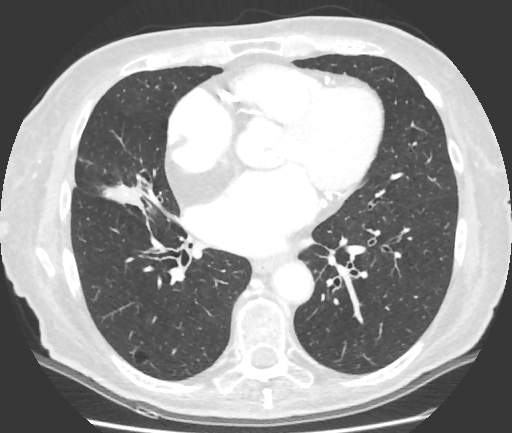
CT of the lungs with intravenous contrast, six axial slices from top to bottom, lung window settings.
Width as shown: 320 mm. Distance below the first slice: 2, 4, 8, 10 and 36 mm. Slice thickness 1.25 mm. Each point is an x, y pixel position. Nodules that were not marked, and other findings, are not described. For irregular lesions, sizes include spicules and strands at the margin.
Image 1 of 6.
There is a solid lung mass in the right lung, measuring about 28 x 18 mm. It lies at (123, 194).
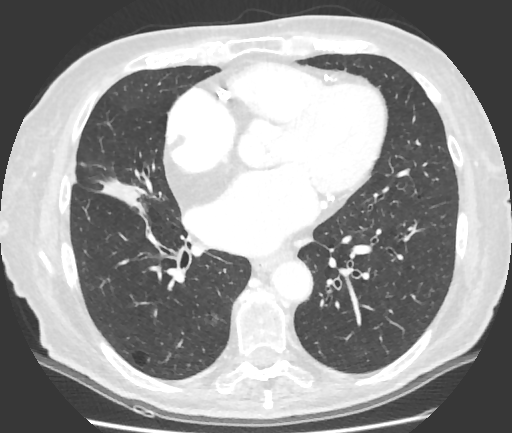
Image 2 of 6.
This slice shows a solid lung mass of about 29 x 15 mm in the right lung. Location on the image: (127, 193).
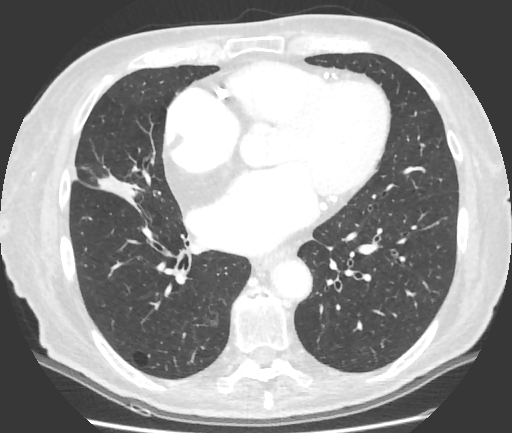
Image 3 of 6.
Solid lung mass in the right lung, about 28 x 12 mm. Location on the image: (111, 184).
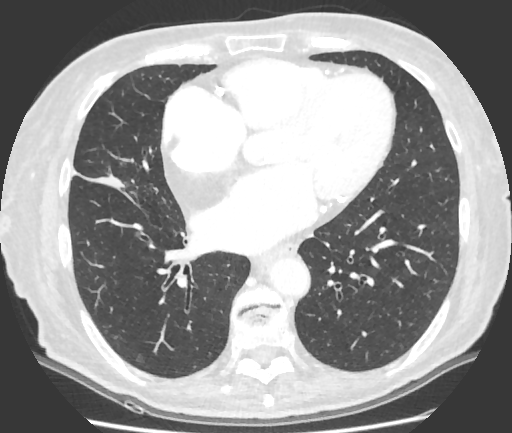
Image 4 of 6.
An elongated, band-like lesion is seen in the right lung; it measures about 21 x 7 mm on this slice. Position: (111, 180).
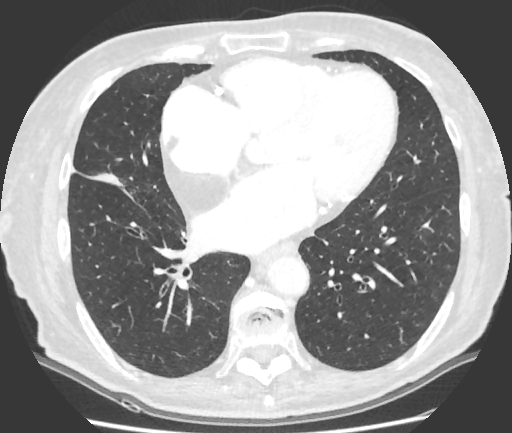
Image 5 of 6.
A band-like opacity is seen in the right lung; it measures about 17 x 6 mm on this slice. It lies at (108, 178).
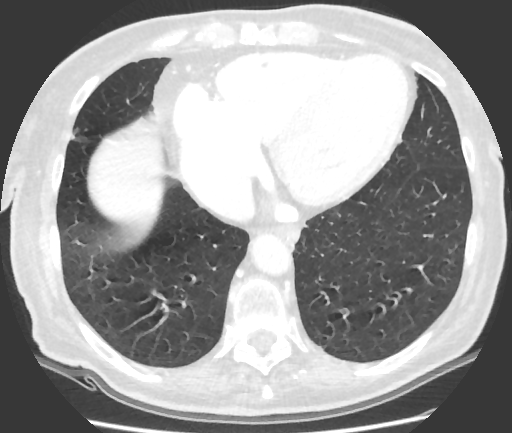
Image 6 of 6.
No nodule is marked on this slice.
IMPRESSION: Solid lung mass in the right lung, up to 29 mm on these images.